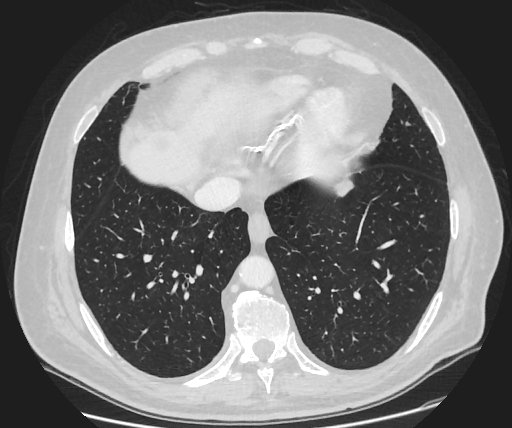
Thoracic CT, contrast-enhanced, transverse slice, lung window (level -450, width 1500 HU).
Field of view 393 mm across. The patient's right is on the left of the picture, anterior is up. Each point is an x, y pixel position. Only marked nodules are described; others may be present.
Description: There is a solid nodule in the left lower lung, measuring about 1.6 x 1.3 cm. Location on the image: (342, 189).
IMPRESSION: Left lower lung: solid nodule, 1.6 cm.